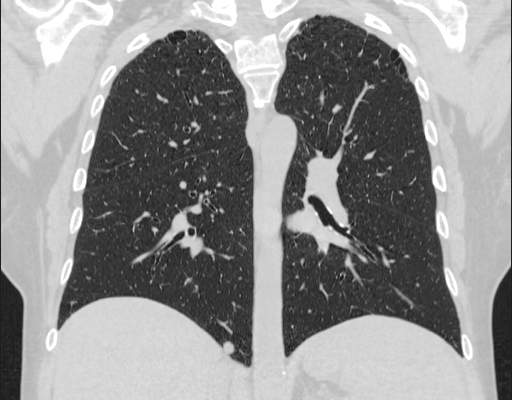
Chest CT without contrast, coronal reformatted image, lung window.
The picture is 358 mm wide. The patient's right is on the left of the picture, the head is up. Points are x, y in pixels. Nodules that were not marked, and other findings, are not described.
This plane shows a solid nodule of about 10 x 7 mm in the basal zone of the right lung. It lies at (229, 347).